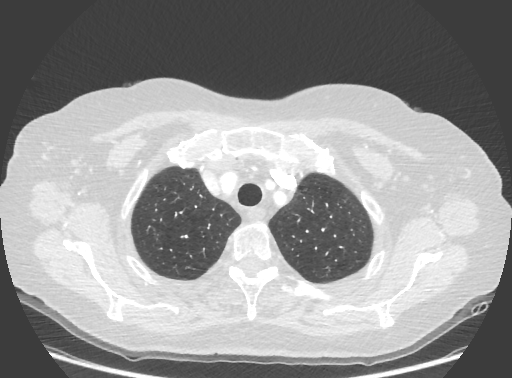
Chest CT, four axial slices from top to bottom, lung window (level -600, width 1600 HU).
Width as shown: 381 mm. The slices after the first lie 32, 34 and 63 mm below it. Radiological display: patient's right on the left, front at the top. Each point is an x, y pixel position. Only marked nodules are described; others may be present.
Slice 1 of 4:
No nodule is recorded at this level.
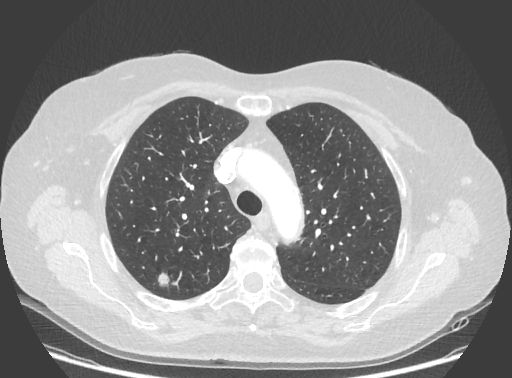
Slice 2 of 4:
A solid nodule is seen in the right upper zone, posterior; it measures about 10 x 8 mm on this slice. It lies at (163, 279).
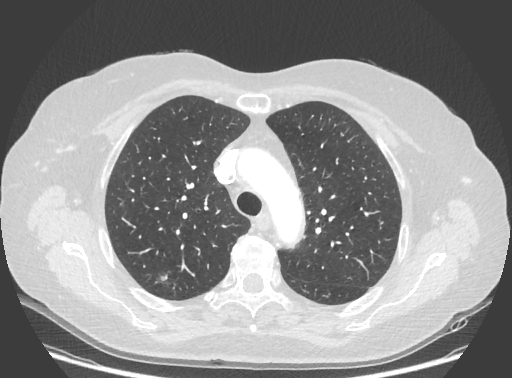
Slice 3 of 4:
It measures about 4 mm on this slice. This slice passes near its lower edge. It lies at (163, 278).
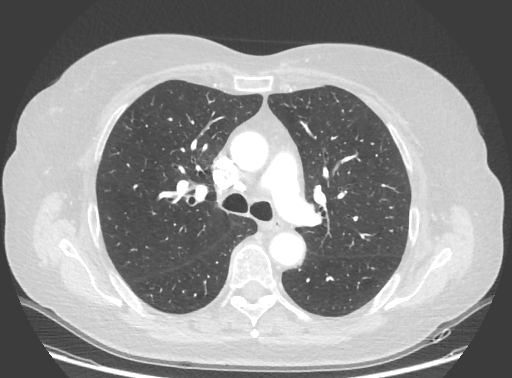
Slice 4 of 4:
No nodule is recorded at this level.
Conclusion: Solid nodule in the right upper lung, up to 10 mm on these images.